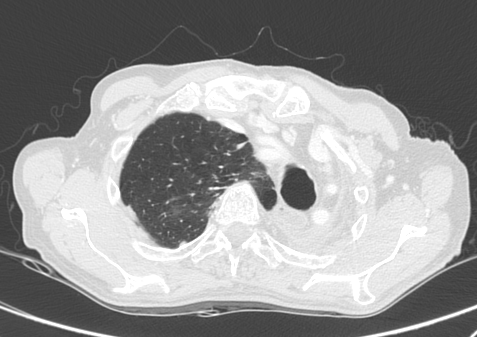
Thoracic CT with intravenous contrast, series of six axial images, cranial to caudal, lung window settings.
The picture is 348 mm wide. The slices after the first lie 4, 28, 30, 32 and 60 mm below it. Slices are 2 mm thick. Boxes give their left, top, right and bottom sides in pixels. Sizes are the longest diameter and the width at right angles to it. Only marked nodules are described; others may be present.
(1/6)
Solid nodule in the right lung, posterior, about 0.6 x 0.4 cm. Position: left=179, top=240, right=187, bottom=246.
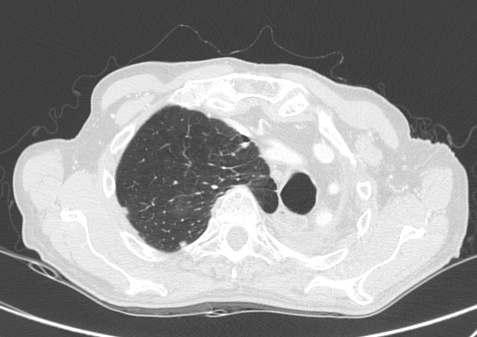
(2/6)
A solid nodule is seen in the right lung, posterior, against the costal pleura; it measures about 0.6 x 0.5 cm on this slice. It lies within left=179, top=240, right=187, bottom=247.
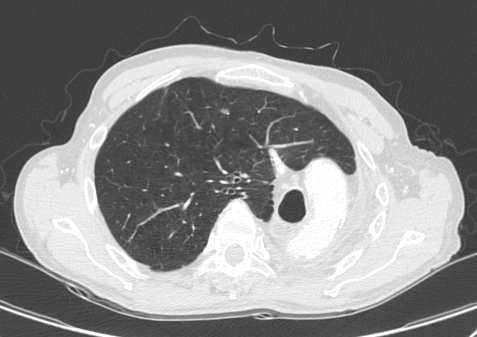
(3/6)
A nodule is seen in the lung, anterior, surrounded by aerated lung; it measures about 0.7 x 0.5 cm on this slice. Its bounding box is left=221, top=108, right=229, bottom=115.
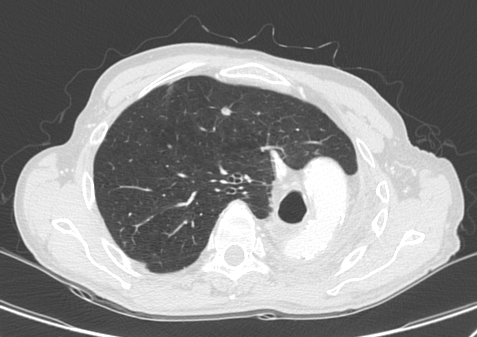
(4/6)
There is a nodule in the lung, anterior, away from the chest wall, measuring about 0.8 x 0.7 cm. It lies within left=222, top=107, right=231, bottom=116.
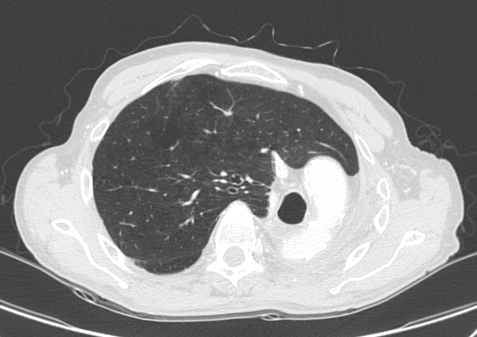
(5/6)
This slice shows a nodule of about 0.5 x 0.4 cm in the lung, anteriorly. Its bounding box is left=226, top=111, right=232, bottom=115.
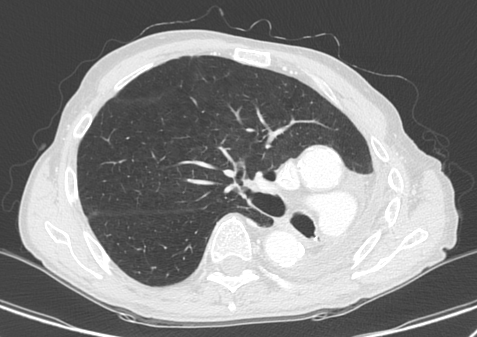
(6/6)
No nodule is recorded at this level.
Conclusion: These slices show two nodules.